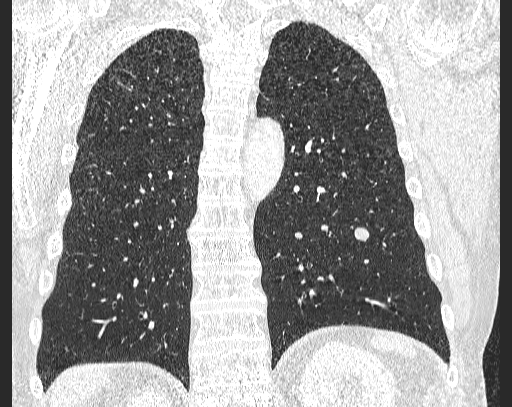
Thoracic CT with intravenous contrast, coronal reformatted image, lung window (level -550, width 1400 HU).
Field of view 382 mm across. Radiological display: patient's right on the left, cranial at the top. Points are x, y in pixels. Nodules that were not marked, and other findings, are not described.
{"findings": "A solid nodule is seen in the left lung; it measures about 1.3 x 1.1 cm on this plane.", "appearance": "It is of uniform soft-tissue density and hides the vessels within it.", "position": "(362, 234)."}